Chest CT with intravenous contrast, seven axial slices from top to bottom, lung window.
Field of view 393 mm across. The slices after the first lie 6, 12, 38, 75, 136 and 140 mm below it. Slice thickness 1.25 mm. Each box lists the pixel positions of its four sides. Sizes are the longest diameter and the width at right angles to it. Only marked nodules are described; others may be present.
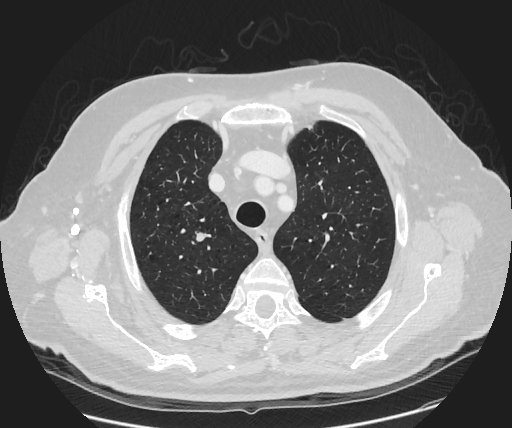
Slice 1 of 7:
Solid nodule in the upper zone of the right lung, about 10 by 10 mm. It lies within left=195, top=231, right=206, bottom=242.
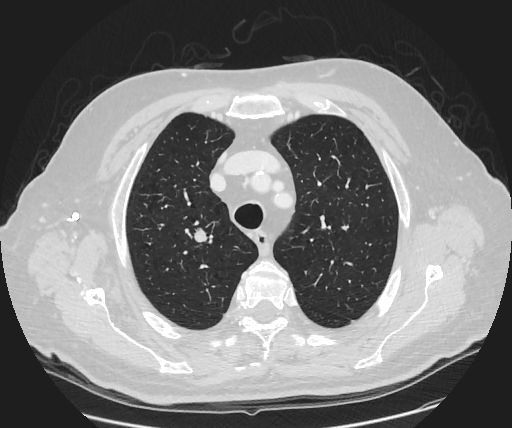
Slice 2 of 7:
A solid nodule is seen in the upper zone of the right lung, away from the chest wall; it measures about 12 by 10 mm on this slice. It lies within left=195, top=228, right=207, bottom=242.
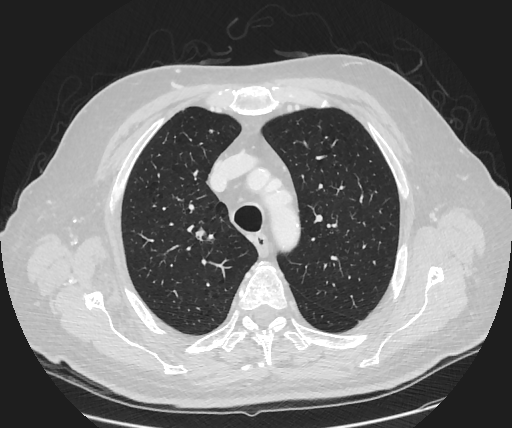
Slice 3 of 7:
Solid nodule in the right upper zone, about 10 by 8 mm. Location on the image: left=195, top=227, right=205, bottom=239.
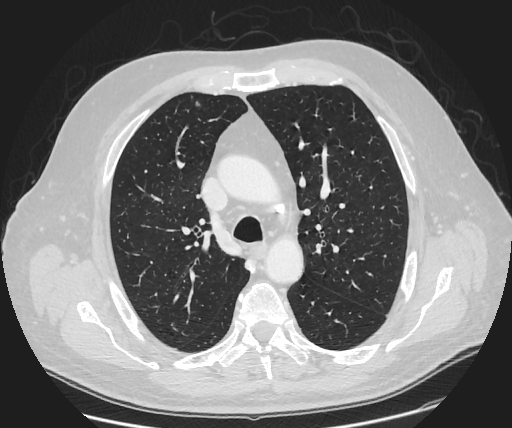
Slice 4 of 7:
A nodule is seen in the right upper lung, anterior, close to the pleura; it measures about 5 mm on this slice. Position: left=195, top=101, right=201, bottom=106.
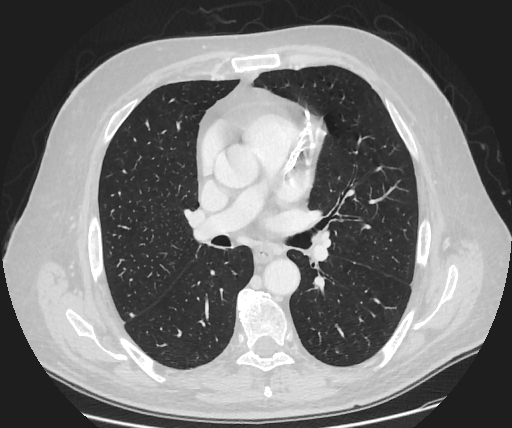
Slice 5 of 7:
There is a nodule in the mid zone of the right lung, posteriorly, close to the pleura, measuring about 6 by 4 mm. Location on the image: left=129, top=313, right=135, bottom=318.
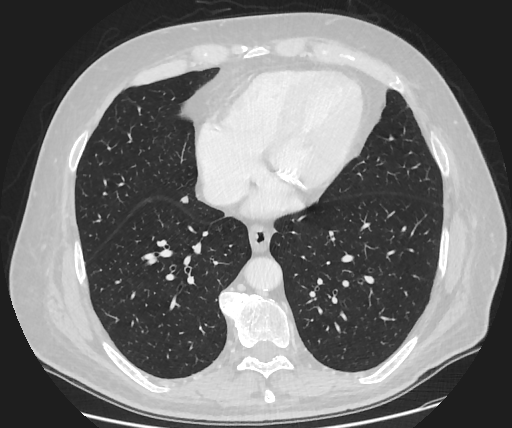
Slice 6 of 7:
There is a nodule in the right lower lung, measuring about 6 mm. It lies within left=181, top=196, right=188, bottom=203.
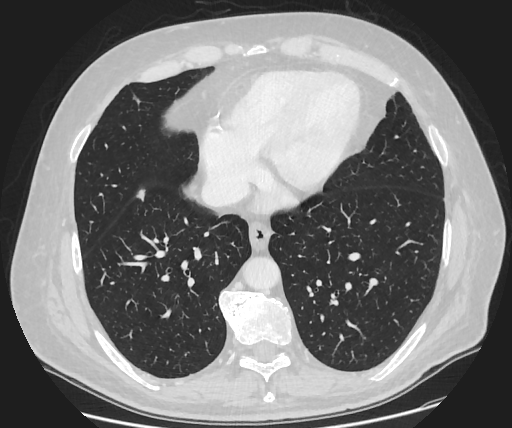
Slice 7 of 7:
This slice shows a solid nodule of about 10 by 7 mm in the right lower lung, surrounded by aerated lung. Its bounding box is left=136, top=189, right=146, bottom=201.
Summary: These slices show multiple nodules in the right lung.